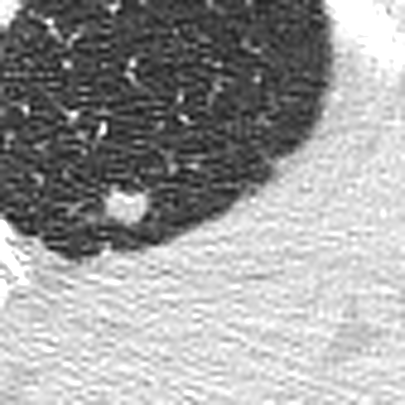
Thoracic CT, targeted transverse slice, lung window (level -500, width 1500 HU).
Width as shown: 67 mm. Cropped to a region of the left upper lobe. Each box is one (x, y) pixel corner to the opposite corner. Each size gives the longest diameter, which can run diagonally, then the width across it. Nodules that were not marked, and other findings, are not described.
{"findings": "There is a solid lesion in the left upper lobe, measuring about 6 mm.", "position": "(111, 193) to (148, 226)."}